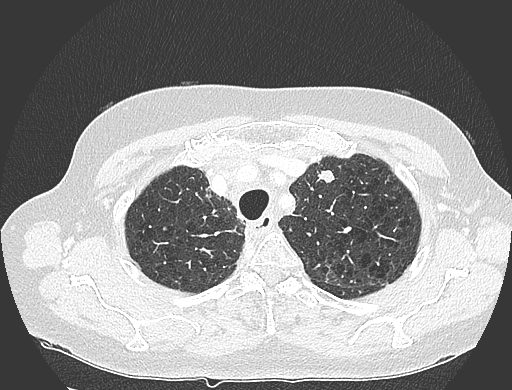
Thoracic CT, contrast-enhanced, axial image, lung window.
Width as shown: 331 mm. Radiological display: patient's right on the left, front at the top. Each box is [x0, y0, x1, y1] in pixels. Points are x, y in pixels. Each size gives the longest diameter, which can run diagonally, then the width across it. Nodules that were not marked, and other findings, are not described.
Description: There are two pulmonary nodules on this slice. (1) 0.3 x 0.3 cm nodule in the right upper lung, at (165, 228). (2) Nodule, 1.1 x 0.9 cm, in the left upper zone, anterior, subpleural, within [318, 170, 334, 183].
Summary: Multiple pulmonary nodules in both lungs, up to 1.1 cm here.